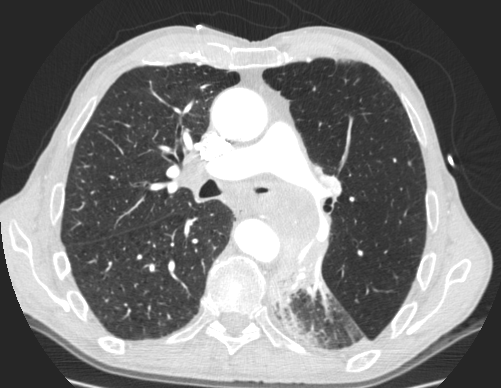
Chest CT, contrast-enhanced, axial slice, lung window settings.
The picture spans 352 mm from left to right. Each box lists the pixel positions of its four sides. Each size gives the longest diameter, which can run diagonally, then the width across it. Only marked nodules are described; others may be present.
FINDINGS: A solid mass is seen in the left lung; it measures about 4.6 x 3.5 cm on this slice. Its bounding box is left=263, top=183, right=319, bottom=238.